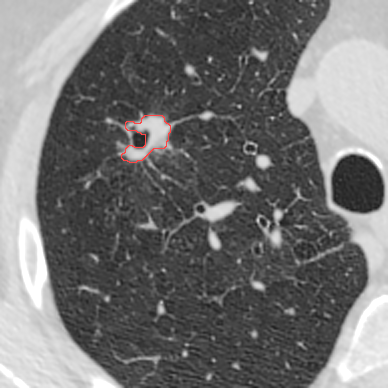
CT of the chest, axial slice, magnified, lung window (level -500, width 1500 HU).
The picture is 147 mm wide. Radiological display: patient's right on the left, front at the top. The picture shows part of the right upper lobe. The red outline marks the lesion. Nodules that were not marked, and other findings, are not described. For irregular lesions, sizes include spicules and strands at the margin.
This slice shows a solid nodule of about 2.1 x 1.6 cm in the right upper lobe.